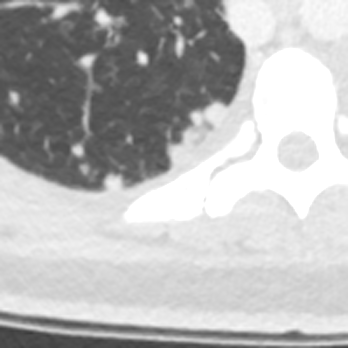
CT of the lungs, series of six enlarged axial images, cranial to caudal, lung window (level -600, width 1600 HU).
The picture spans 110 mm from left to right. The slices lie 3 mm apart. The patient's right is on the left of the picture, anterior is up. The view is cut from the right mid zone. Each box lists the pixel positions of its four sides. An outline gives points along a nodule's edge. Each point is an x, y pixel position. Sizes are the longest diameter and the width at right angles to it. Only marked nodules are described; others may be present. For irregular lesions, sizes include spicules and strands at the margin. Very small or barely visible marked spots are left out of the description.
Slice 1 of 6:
There are six pulmonary nodules on this slice. (1) Nodule, 4 mm, in the right lung, within left=9, top=93, right=19, bottom=104. (2) 4 mm nodule in the right lung, within left=73, top=145, right=85, bottom=155. (3) Nodule, 5 mm, in the right lung, within left=79, top=161, right=90, bottom=176. (4) Nodule, 8 by 6 mm, in the right lung, surrounded by aerated lung, within left=94, top=5, right=113, bottom=29. (5) 7 mm nodule in the right lung, within left=103, top=173, right=123, bottom=191. (6) 26 by 13 mm solid nodule in the mid zone of the right lung, within left=168, top=100, right=233, bottom=166.
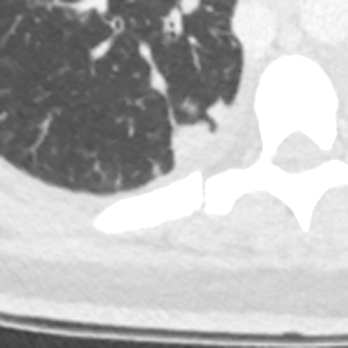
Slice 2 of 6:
This slice shows at least two nodules. (1) Nodule, 11 by 5 mm, in the right lung, away from the chest wall, within left=150, top=69, right=169, bottom=99. (2) 27 by 15 mm cluster of touching nodules or irregular nodule in the right mid zone, within left=170, top=99, right=228, bottom=169.
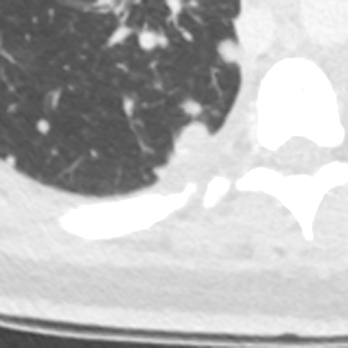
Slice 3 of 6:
At least five nodules are seen on this slice. (1) 4 mm nodule in the right lung, abutting the pleura, within left=5, top=156, right=15, bottom=165. (2) Nodule, 6 by 4 mm, in the right lung, within left=37, top=121, right=50, bottom=137. (3) 23 by 9 mm solid nodule in the right mid zone, outline (211, 131) (201, 126) (188, 126) (180, 134) (170, 160) (154, 174) (154, 178) (165, 176) (185, 158) (213, 141). (4) 8 by 6 mm solid nodule in the right mid lung, within left=180, top=98, right=202, bottom=118. (5) 9 by 6 mm nodule in the right lung, within left=220, top=40, right=240, bottom=64.
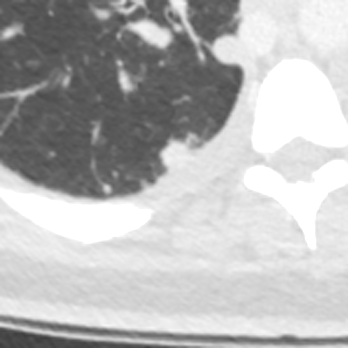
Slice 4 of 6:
Three nodules are seen on this slice. (1) 16 by 7 mm nodule in the right lung, surrounded by aerated lung, within left=127, top=21, right=173, bottom=50. (2) Solid nodule, 11 by 8 mm, in the mid zone of the right lung, within left=156, top=142, right=190, bottom=169. (3) 10 by 9 mm nodule in the right lung, abutting the mediastinal or hilar structures, within left=213, top=37, right=244, bottom=64.
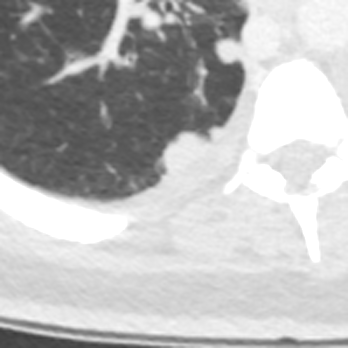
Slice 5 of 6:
This slice shows two pulmonary nodules. (1) 24 by 11 mm solid nodule in the right mid lung, within left=159, top=124, right=221, bottom=176. (2) 9 mm nodule in the right lung, against the mediastinum or hilum, within left=217, top=40, right=240, bottom=64.
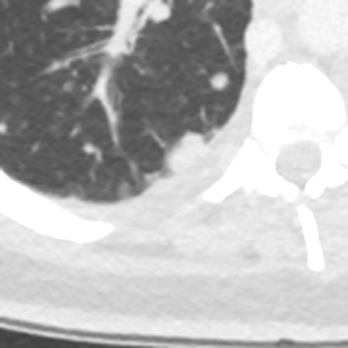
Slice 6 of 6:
At least three nodules are seen on this slice. (1) 7 by 4 mm nodule in the right lung, within left=83, top=142, right=105, bottom=158. (2) 17 by 11 mm solid nodule in the right mid lung, within left=159, top=131, right=207, bottom=173. (3) 7 mm nodule in the right lung, within left=210, top=72, right=230, bottom=92.
IMPRESSION: These slices show multiple nodules in the right lung.